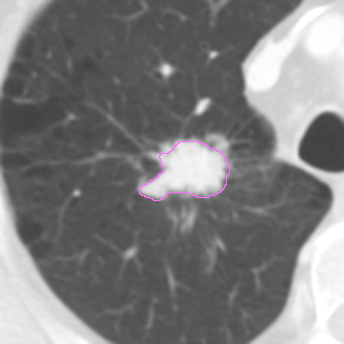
Thoracic CT, targeted axial image, lung window.
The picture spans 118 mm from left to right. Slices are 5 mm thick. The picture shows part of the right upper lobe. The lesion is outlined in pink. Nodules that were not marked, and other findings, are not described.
Description: Solid mass in the right upper lobe, about 31 by 20 mm.